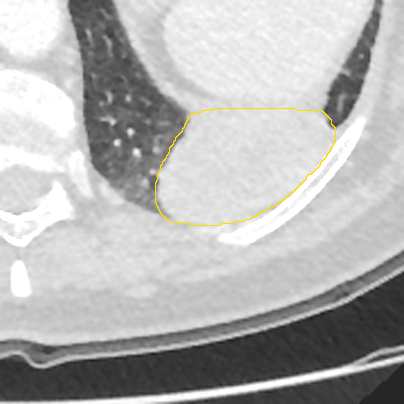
CT of the chest, magnified axial image, lung window settings.
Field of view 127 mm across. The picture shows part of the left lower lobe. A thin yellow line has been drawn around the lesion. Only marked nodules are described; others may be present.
There is an ovoid solid mass in the left lower lobe, measuring about 60 by 36 mm. It is of uniform soft-tissue density and hides the vessels within it.